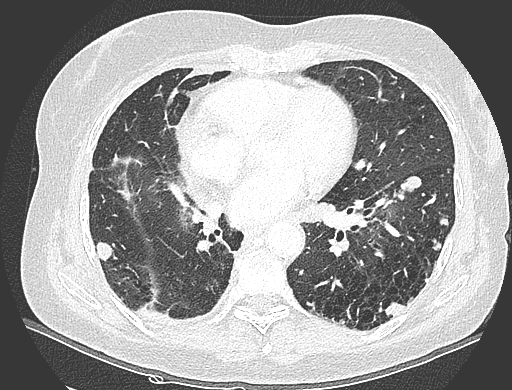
Chest CT, contrast-enhanced, seven axial slices from top to bottom, lung window (level -600, width 1500 HU).
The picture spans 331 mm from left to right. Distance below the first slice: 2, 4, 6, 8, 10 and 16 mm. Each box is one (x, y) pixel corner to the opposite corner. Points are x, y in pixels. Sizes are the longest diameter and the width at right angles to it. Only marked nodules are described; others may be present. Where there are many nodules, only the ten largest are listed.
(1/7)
At least five nodules are seen on this slice. (1) Nodule, 13 x 11 mm, in the right lower zone, posteriorly, abutting the pleura, within (97, 242) to (113, 261). (2) 14 x 9 mm nodule in the left lung, posteriorly, in contact with the chest wall pleura, within (385, 302) to (406, 316). (3) Nodule, 14 x 9 mm, in the left lung, within (401, 176) to (421, 192). (4) Irregular nodule or cluster of touching nodules, 9 x 7 mm, in the left lung, within (432, 239) to (442, 251). (5) 6 mm nodule in the left lung, within (440, 219) to (448, 225).
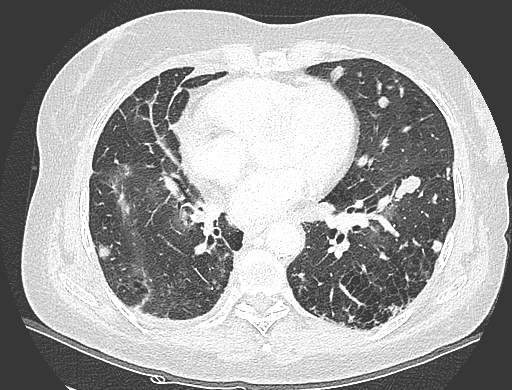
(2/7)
This slice shows at least eight nodules. (1) Nodule, 9 mm, in the right lower lung, posterior, within (99, 245) to (110, 257). (2) 5 x 3 mm nodule in the lower zone of the left lung, posteriorly, at (301, 276). (3) Nodule, 11 x 7 mm, in the left lower lung, anteriorly, within (329, 66) to (343, 81). (4) 8 mm nodule in the lower zone of the left lung, anteriorly, surrounded by aerated lung, within (378, 97) to (389, 108). (5) 6 mm nodule in the left lung, posteriorly, within (389, 307) to (398, 313). (6) Nodule, 20 x 11 mm, in the left lung, away from the chest wall, within (396, 176) to (421, 197). (7) 9 x 7 mm nodule in the left lung, in contact with the chest wall pleura, within (431, 241) to (442, 253). (8) Cluster of touching nodules or irregular nodule, 6 x 4 mm, in the left lower lung, at (448, 170).
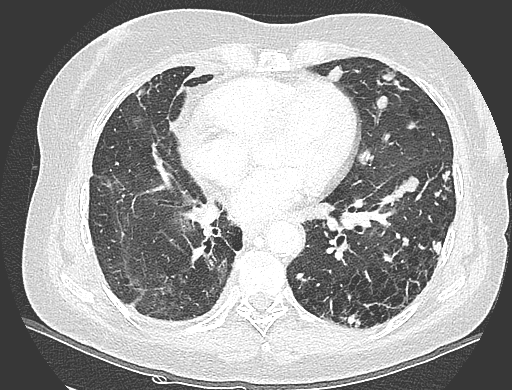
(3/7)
This slice shows at least nine nodules. (1) 6 mm nodule in the left lower zone, posteriorly, within (296, 273) to (305, 281). (2) 12 x 8 mm nodule in the left lower lung, anteriorly, within (329, 65) to (343, 82). (3) 10 x 8 mm cluster of touching nodules or irregular nodule in the left lower zone, posterior, within (348, 314) to (360, 328). (4) Nodule, 10 x 7 mm, in the left lower zone, anteriorly, surrounded by aerated lung, within (377, 96) to (387, 110). (5) Nodule, 9 x 6 mm, in the lower zone of the left lung, anterior, within (382, 72) to (395, 81). (6) Nodule, 7 x 5 mm, in the lower zone of the left lung, away from the chest wall, within (402, 237) to (409, 247). (7) 17 x 10 mm nodule in the left lung, away from the chest wall, within (396, 176) to (419, 198). (8) Nodule, 8 mm, in the left lung, abutting the pleura, within (431, 241) to (441, 253). (9) 6 x 4 mm nodule in the lower zone of the left lung, within (443, 171) to (450, 180).
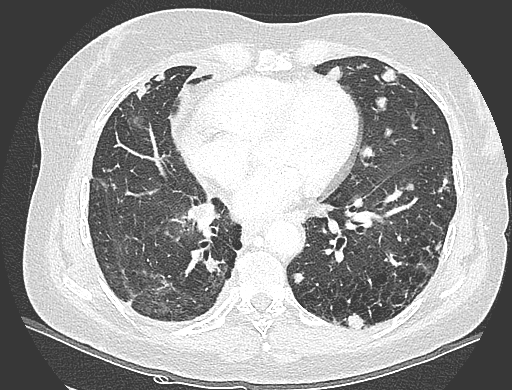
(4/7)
11 nodules are seen on this slice. (1) 12 x 6 mm nodule in the right lower lung, anteriorly, abutting the pleura, within (137, 84) to (150, 99). (2) 9 x 4 mm nodule in the lower zone of the right lung, anteriorly, in contact with the chest wall pleura, within (153, 73) to (164, 81). (3) 13 x 9 mm nodule in the right lower lung, posterior, surrounded by aerated lung, within (204, 253) to (218, 273). (4) 7 mm nodule in the lower zone of the left lung, posteriorly, within (294, 274) to (304, 284). (5) 10 x 8 mm nodule in the lower zone of the left lung, anterior, within (327, 66) to (339, 80). (6) Nodule, 12 x 10 mm, in the lower zone of the left lung, posterior, in contact with the chest wall pleura, within (348, 313) to (363, 329). (7) Nodule, 8 mm, in the left lower lung, anterior, within (377, 96) to (386, 107). (8) 10 x 8 mm nodule in the lower zone of the left lung, anterior, within (382, 70) to (396, 82). (9) Nodule, 5 mm, in the left lung, within (407, 184) to (414, 190). (10) 10 x 4 mm nodule in the left lower zone, in contact with the chest wall pleura, within (439, 179) to (448, 191).
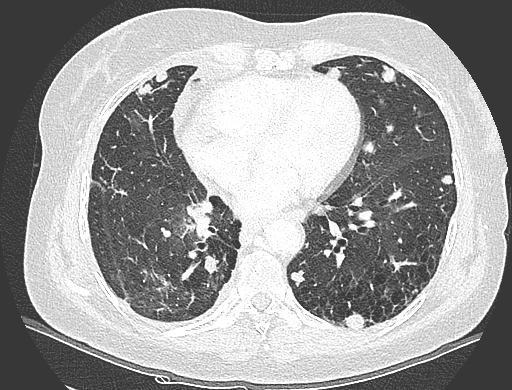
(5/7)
This slice shows at least 11 nodules. (1) Nodule, 10 x 7 mm, in the right lower lung, anterior, in contact with the chest wall pleura, within (138, 83) to (152, 94). (2) Nodule, 8 x 6 mm, in the lower zone of the right lung, anteriorly, against the costal pleura, within (157, 71) to (167, 81). (3) Nodule, 8 x 6 mm, in the lower zone of the right lung, surrounded by aerated lung, within (160, 228) to (171, 238). (4) Nodule, 12 x 7 mm, in the right lower lung, posterior, within (206, 257) to (215, 274). (5) Nodule, 10 x 9 mm, in the left lower lung, posteriorly, within (292, 271) to (305, 286). (6) Nodule, 11 x 8 mm, in the lower zone of the left lung, anteriorly, within (325, 67) to (341, 79). (7) Nodule, 13 x 11 mm, in the left lower zone, posterior, in contact with the chest wall pleura, within (345, 314) to (364, 329). (8) Nodule, 10 x 9 mm, in the left lower zone, anteriorly, within (383, 69) to (395, 82). (9) Cluster of touching nodules or irregular nodule, 3 mm, in the lower zone of the left lung, posteriorly, abutting the pleura, within (412, 289) to (418, 295). (10) 8 mm nodule in the left lower lung, abutting the pleura, within (442, 174) to (452, 184).
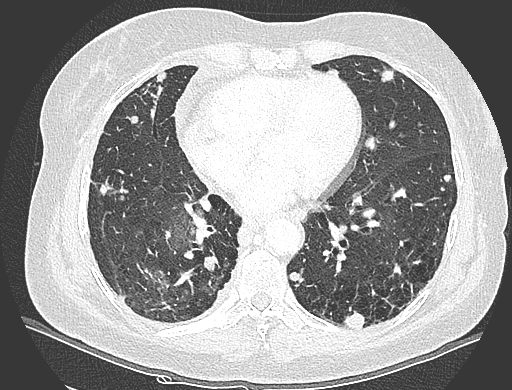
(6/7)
12 nodules are seen on this slice. (1) 8 x 5 mm nodule in the lower zone of the right lung, within (100, 184) to (107, 196). (2) 6 mm nodule in the right lower zone, anteriorly, within (131, 116) to (139, 123). (3) Nodule, 8 x 5 mm, in the lower zone of the right lung, anterior, against the costal pleura, within (157, 72) to (167, 81). (4) 7 x 4 mm nodule in the right lower zone, at (167, 234). (5) Nodule, 11 x 9 mm, in the lower zone of the right lung, posteriorly, away from the chest wall, within (204, 257) to (215, 272). (6) 7 mm nodule in the left lower lung, posteriorly, within (289, 272) to (299, 281). (7) 8 x 4 mm nodule in the lower zone of the left lung, anterior, within (327, 70) to (338, 77). (8) Nodule, 7 mm, in the left lower lung, away from the chest wall, within (339, 225) to (347, 233). (9) 12 x 11 mm nodule in the left lower lung, posterior, abutting the pleura, within (346, 312) to (364, 328). (10) Nodule, 10 x 7 mm, in the lower zone of the left lung, anterior, within (382, 71) to (392, 83).
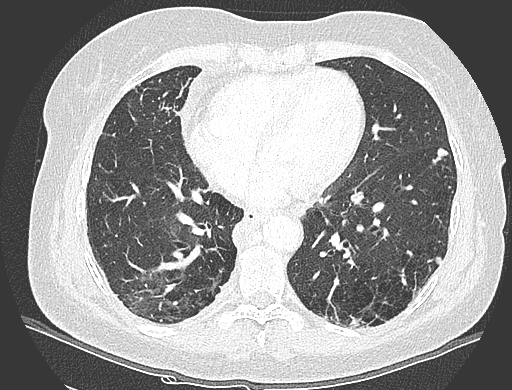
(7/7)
This slice shows five pulmonary nodules. (1) Nodule, 3 mm, in the right lower lung, posteriorly, in contact with the chest wall pleura, at (162, 320). (2) 5 mm nodule in the lower zone of the left lung, posteriorly, at (438, 259). (3) Nodule, 8 x 6 mm, in the left lower lung, within (437, 148) to (448, 157). (4) Nodule, 2 mm, in the lower zone of the left lung, peripheral, at (450, 187). (5) 3 mm nodule in the lower zone of the left lung, against the costal pleura, at (453, 192).
Impression: These slices show multiple nodules in both lungs.